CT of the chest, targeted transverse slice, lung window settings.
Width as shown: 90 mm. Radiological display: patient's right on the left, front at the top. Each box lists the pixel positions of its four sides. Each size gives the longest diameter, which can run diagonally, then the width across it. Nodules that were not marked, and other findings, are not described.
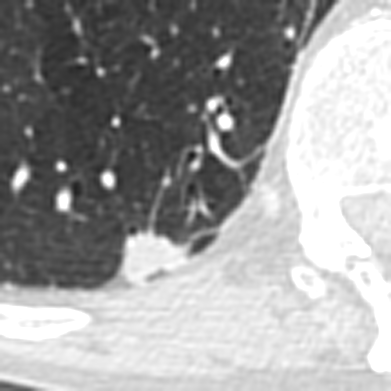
FINDINGS: There is a solid nodule in the lung, measuring about 18 x 11 mm. It is of uniform soft-tissue density and hides the vessels within it. It lies within left=117, top=235, right=187, bottom=285.